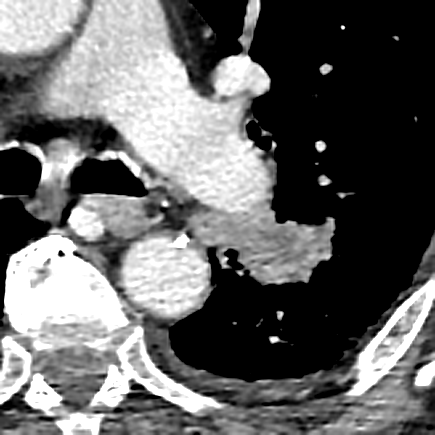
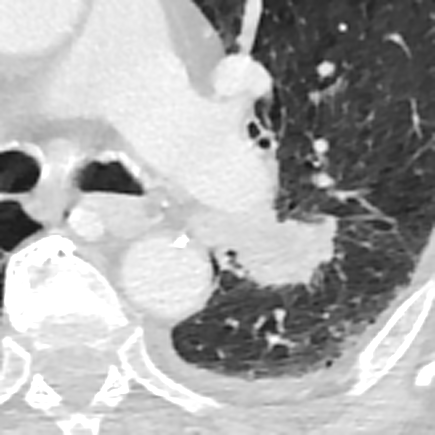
Thoracic CT, magnified axial image, shown in a soft-tissue window and a lung window.
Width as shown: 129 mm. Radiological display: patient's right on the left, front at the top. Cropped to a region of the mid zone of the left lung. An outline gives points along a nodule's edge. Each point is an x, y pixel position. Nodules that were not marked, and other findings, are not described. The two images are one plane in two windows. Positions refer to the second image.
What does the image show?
Solid mass in the left mid lung, abutting the mediastinal or hilar structures, about 4.5 x 2.6 cm.
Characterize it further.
It is of uniform soft-tissue density and hides the vessels within it. On the soft-tissue window it remains visible, about 70 HU.
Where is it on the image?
Its edge follows 188,222 188,230 196,245 239,277 264,288 311,288 322,280 336,258 339,247 339,224 335,215 304,212 279,217 271,202 242,215 210,215.